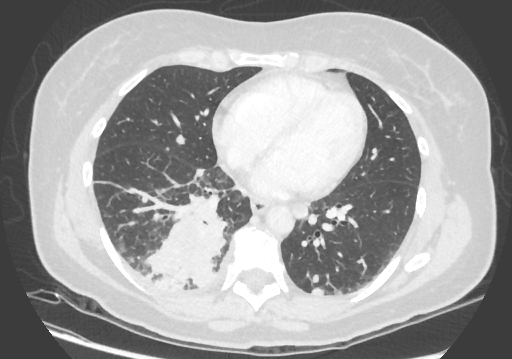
CT of the lungs with intravenous contrast, axial slice, lung window.
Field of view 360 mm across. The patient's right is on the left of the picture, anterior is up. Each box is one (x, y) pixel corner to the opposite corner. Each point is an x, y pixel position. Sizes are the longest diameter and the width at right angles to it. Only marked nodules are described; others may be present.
{"findings": "There are six pulmonary lesions on this slice. (1) 4 mm lung nodule in the right lung, at (144, 199). (2) Lung nodule, 7 mm, in the right lung, surrounded by aerated lung, within (177, 135) to (184, 144). (3) Solid mass, 75 x 49 mm, in the right lung, posteriorly, within (146, 195) to (226, 291). (4) 7 x 5 mm lung nodule in the right lung, within (196, 169) to (205, 176). (5) Lung nodule, 6 mm, in the left lung, posteriorly, within (313, 276) to (319, 282). (6) 10 x 5 mm lung nodule in the left lung, posteriorly, in contact with the chest wall pleura, within (310, 289) to (324, 295).", "impression": "Multiple pulmonary lesions in both lungs, up to 75 mm here."}